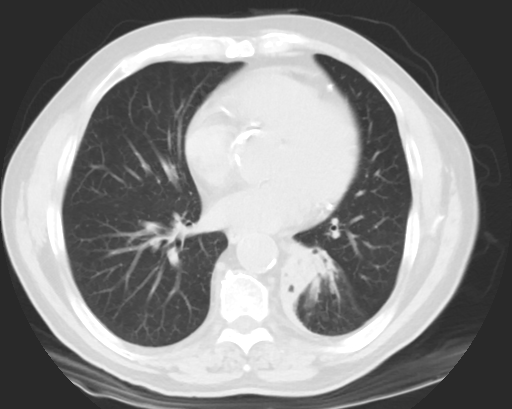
Thoracic CT, non-contrast, axial slice, lung window.
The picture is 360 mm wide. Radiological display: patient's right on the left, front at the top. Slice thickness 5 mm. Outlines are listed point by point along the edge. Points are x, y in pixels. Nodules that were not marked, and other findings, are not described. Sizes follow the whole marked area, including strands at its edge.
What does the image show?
Solid lung mass in the left lung, posteriorly, about 60 x 44 mm.
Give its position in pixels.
Its outline runs through 292,240 281,296 284,309 302,324 297,316 301,295 306,289 304,309 315,306 320,276 338,301 340,269 324,248.